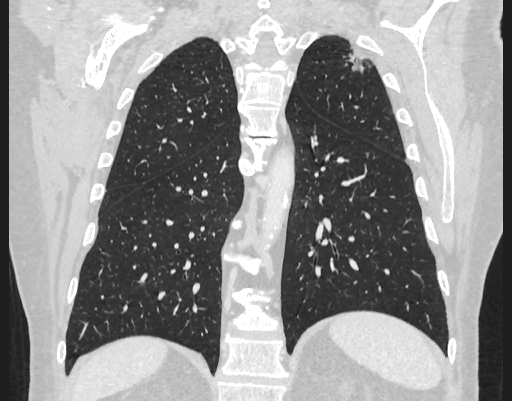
Thoracic CT with intravenous contrast, coronal reformat, lung window.
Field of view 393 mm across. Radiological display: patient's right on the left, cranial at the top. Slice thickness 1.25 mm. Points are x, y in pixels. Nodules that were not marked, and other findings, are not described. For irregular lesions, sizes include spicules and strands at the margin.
- Findings: A cluster of touching nodules or irregular nodule is seen in the left upper lung; it measures about 22 x 16 mm on this plane.
- Position: It lies at (357, 58).